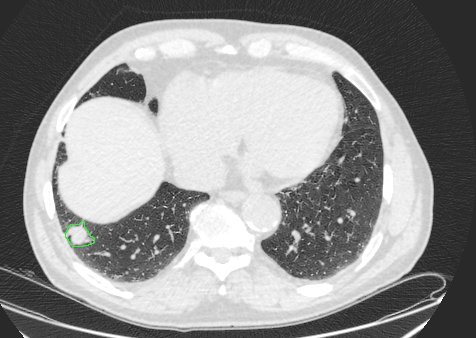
Chest CT without contrast, transverse slice, lung window settings.
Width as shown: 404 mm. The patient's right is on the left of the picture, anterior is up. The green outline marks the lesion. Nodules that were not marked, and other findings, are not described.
FINDINGS: This slice shows a solid pulmonary nodule of about 24 by 22 mm in the right lung, posterior.